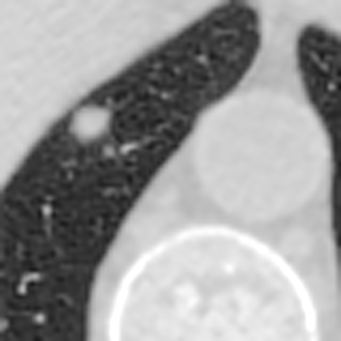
CT of the lungs, series of four enlarged axial images, cranial to caudal, lung window (level -450, width 1500 HU).
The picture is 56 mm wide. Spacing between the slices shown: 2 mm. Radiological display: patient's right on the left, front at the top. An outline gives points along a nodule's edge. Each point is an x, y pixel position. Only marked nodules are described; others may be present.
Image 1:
There is a solid nodule in the lung, measuring about 0.7 x 0.6 cm in its largest part. On this slice it appears as two separate parts. Its outline runs through 75,115 73,134 84,144 101,144 109,112.
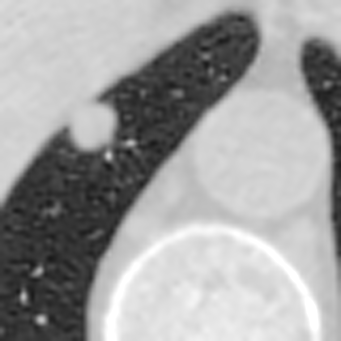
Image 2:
Rounded solid nodule in the lung, about 0.9 x 0.8 cm. It is dense throughout, with no ground-glass part. Its outline runs through 116,111 100,103 87,107 73,121 73,143 83,152 104,152 118,138.
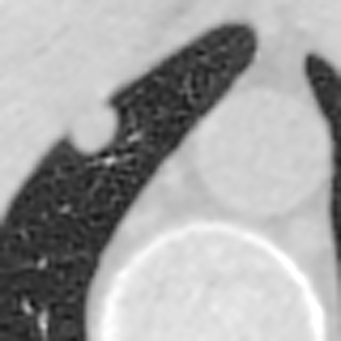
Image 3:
This slice shows a solid nodule of about 0.9 x 0.6 cm in the lung. Its edge follows 118,112 94,112 78,128 74,144 89,157 108,148 123,127.
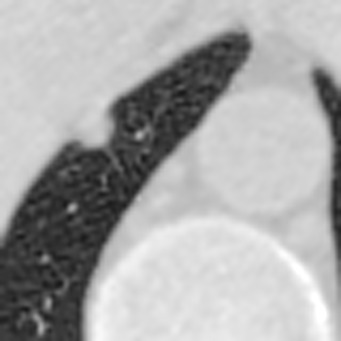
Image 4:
A solid nodule is seen in the lung; it measures about 0.8 x 0.5 cm on this slice. Outline: 113,116 102,113 77,138 78,148 104,152 114,142.
IMPRESSION: Solid nodule in the lung. It is 0.9 x 0.8 cm at its widest and spans 9 mm craniocaudally.